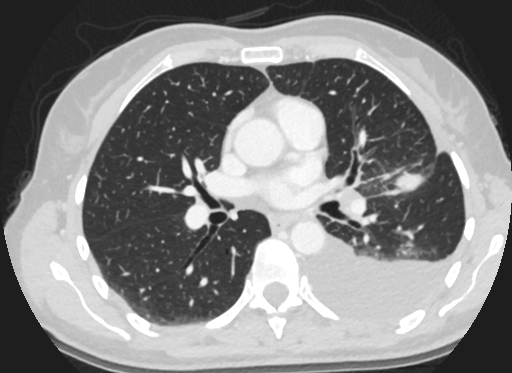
CT of the chest, series of five axial images, cranial to caudal, lung window settings.
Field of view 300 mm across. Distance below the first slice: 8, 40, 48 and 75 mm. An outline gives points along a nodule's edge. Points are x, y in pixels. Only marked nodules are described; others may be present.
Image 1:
A solid mass is seen in the left lung; it measures about 2.8 x 1.4 cm on this slice. Outline: (427, 179) (421, 174) (412, 175) (406, 171) (403, 171) (402, 174) (395, 179) (395, 188) (383, 195) (396, 196) (402, 193) (415, 191) (422, 186).
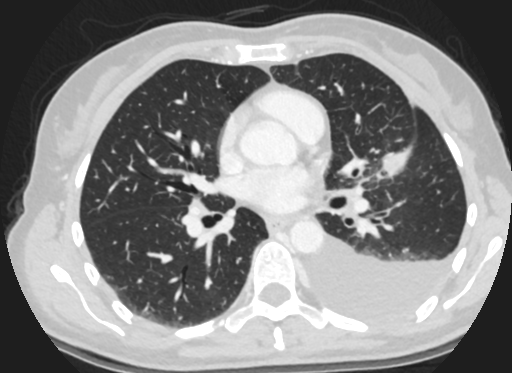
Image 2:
About 2.5 x 1.5 cm here. Outline: (413, 145) (409, 145) (399, 152) (387, 153) (381, 159) (382, 164) (380, 172) (389, 177) (397, 176) (403, 173) (412, 156).
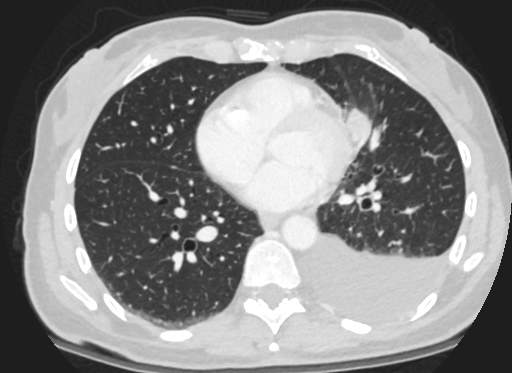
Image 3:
About 2.4 x 1.4 cm here. Outline: (354, 108) (349, 115) (348, 125) (352, 138) (360, 148) (370, 132) (371, 125) (368, 118) (358, 109).
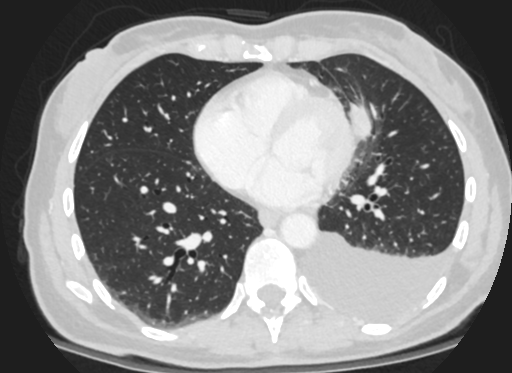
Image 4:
At this level it is about 2.4 x 1.2 cm. Its edge follows (350, 103) (351, 109) (349, 116) (359, 142) (361, 140) (365, 140) (370, 135) (371, 123) (363, 105).
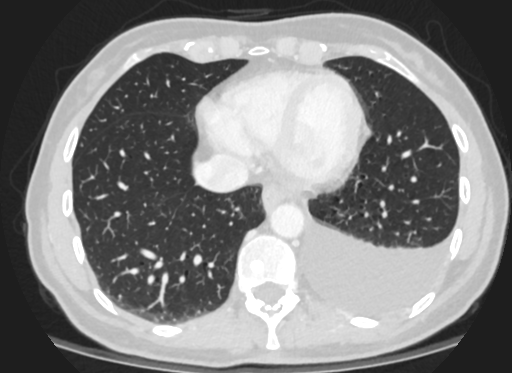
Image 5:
No marked nodule on this slice.
IMPRESSION: Solid mass in the left lung, up to 2.8 cm on these images.